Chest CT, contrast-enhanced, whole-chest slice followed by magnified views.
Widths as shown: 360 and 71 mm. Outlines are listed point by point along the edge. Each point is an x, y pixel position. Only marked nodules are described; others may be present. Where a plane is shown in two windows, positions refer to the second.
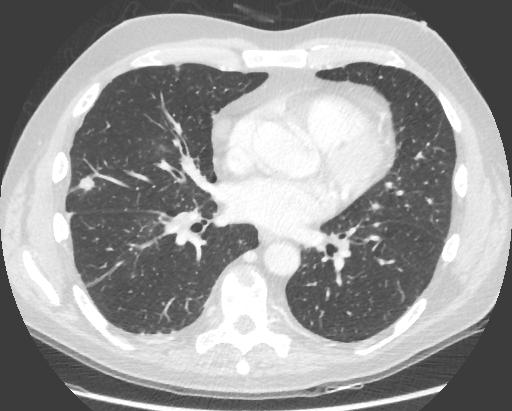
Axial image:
Solid nodule in the right lung, close to the pleura, about 11 x 10 mm. Its edge follows 94,183 88,176 85,177 81,181 80,188 89,190 94,186.
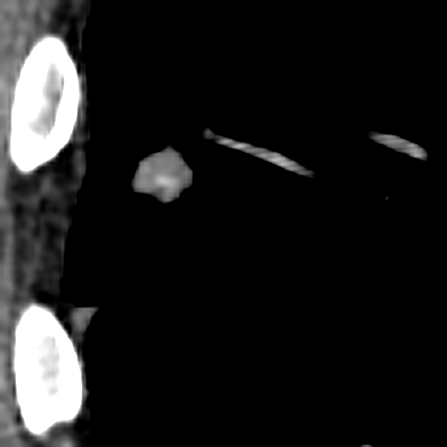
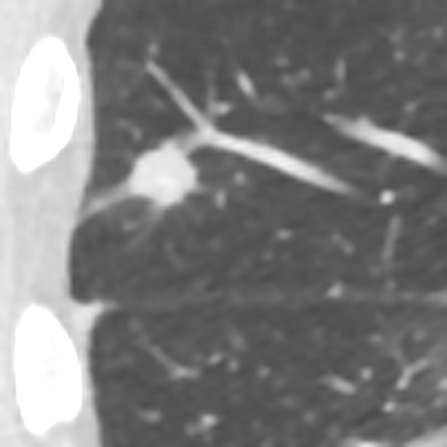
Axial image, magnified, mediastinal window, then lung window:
The nodule measures about 11 x 10 mm here. Its edge follows 171,143 142,157 133,179 135,198 173,207 198,187 193,165.
Conclusion: Solid nodule in the right lung, up to 11 mm on these images.